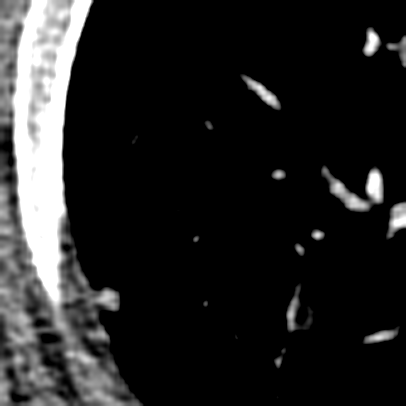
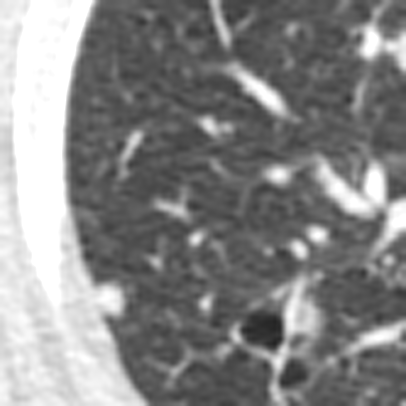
Thoracic CT, one pulmonary nodule in several planes.
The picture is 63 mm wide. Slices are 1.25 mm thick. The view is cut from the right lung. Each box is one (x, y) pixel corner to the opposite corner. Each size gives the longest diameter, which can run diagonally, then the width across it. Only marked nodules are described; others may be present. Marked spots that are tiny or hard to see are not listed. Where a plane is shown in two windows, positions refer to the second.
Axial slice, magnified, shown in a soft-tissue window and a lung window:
There is a pulmonary nodule in the right lung, in contact with the chest wall pleura, measuring about 0.6 x 0.4 cm. It lies within (93, 284) to (126, 317).
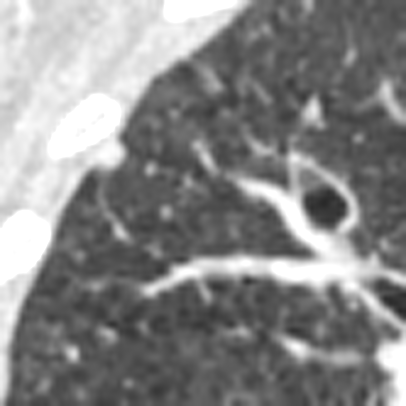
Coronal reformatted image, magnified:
This plane shows a pulmonary nodule of about 0.5 x 0.4 cm in the right lung. It lies within (98, 142) to (125, 167).
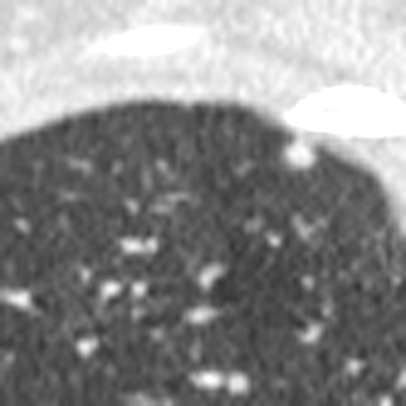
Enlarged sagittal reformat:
This plane shows a pulmonary nodule of about 0.5 x 0.4 cm in the right lung. It lies within (286, 142) to (317, 167).
Summary: Pulmonary nodule in the right lung. It has a volume of about 60 mm³ and a craniocaudal extent of 4 mm.